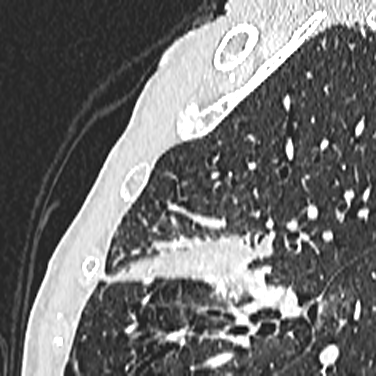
CT of the chest, targeted sagittal reformatted image, lung window settings.
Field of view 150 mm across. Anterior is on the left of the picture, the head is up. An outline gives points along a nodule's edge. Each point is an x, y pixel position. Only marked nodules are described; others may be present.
{"findings": "Elongated, band-like lesion in the lung, about 6.7 x 1.6 cm.", "appearance": "It is dense throughout, with no ground-glass part.", "position": "(273, 248) (270, 244) (245, 244) (242, 238) (173, 244) (150, 260) (129, 263) (109, 280) (137, 281) (157, 275) (203, 278) (242, 272) (257, 256) (271, 259)."}